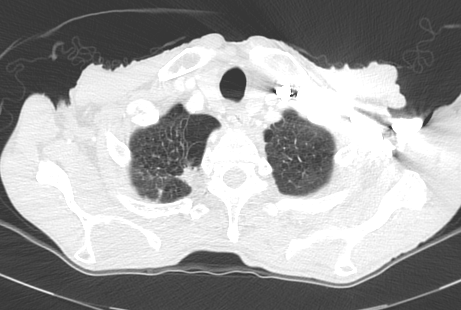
CT of the lungs, an overview slice, then enlarged views.
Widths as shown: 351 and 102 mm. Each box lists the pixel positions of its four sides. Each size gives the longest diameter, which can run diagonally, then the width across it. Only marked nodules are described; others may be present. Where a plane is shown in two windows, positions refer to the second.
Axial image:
Solid nodule in the right upper lobe, posterior, about 18 x 17 mm. Its bounding box is left=181, top=168, right=204, bottom=189.
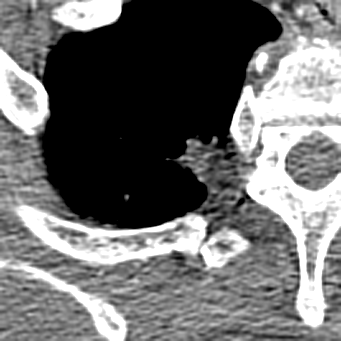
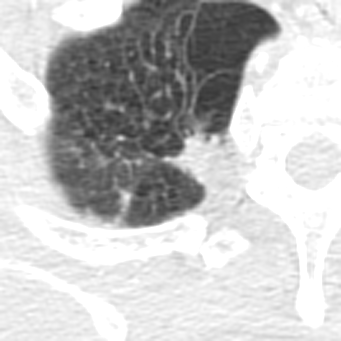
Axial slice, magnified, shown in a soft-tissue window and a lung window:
A solid nodule is seen in the lung; it measures about 18 x 17 mm on this slice. Position: left=178, top=137, right=238, bottom=192.
Impression: Solid nodule in the right upper lobe, up to 18 mm on these images.